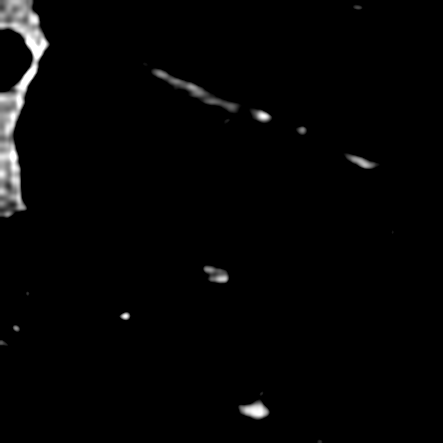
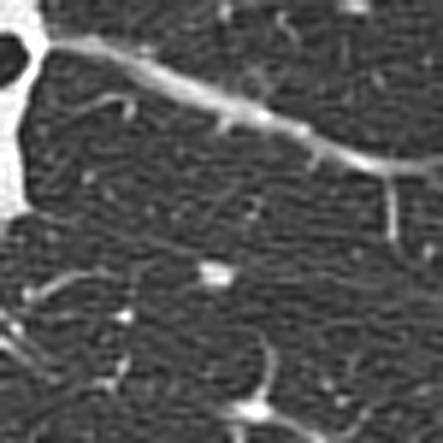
Chest CT, multiplanar views of a nodule.
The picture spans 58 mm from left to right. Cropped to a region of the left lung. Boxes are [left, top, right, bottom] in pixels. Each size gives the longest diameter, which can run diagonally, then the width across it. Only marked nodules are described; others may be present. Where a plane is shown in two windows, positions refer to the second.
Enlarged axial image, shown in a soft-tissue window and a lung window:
This slice shows a nodule of about 5 mm in the left lung, surrounded by aerated lung. Its bounding box is [201, 260, 235, 288].
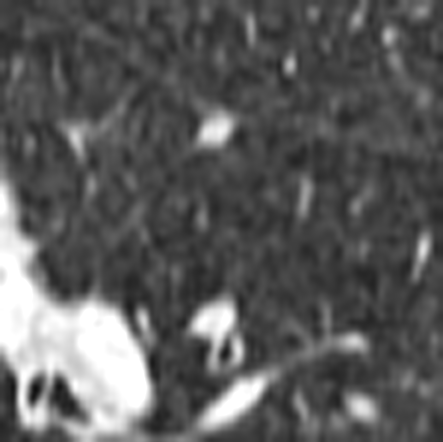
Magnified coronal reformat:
A nodule is seen in the left lung; it measures about 5 mm on this plane. It lies within [200, 114, 233, 144].
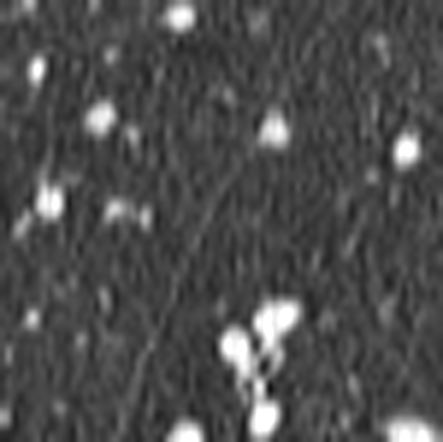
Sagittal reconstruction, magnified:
There is a nodule in the left lung, measuring about 4 mm. Its bounding box is [261, 114, 289, 144].
Summary: Nodule in the left lung. It has a volume of about 54 mm³ and a craniocaudal extent of 4 mm.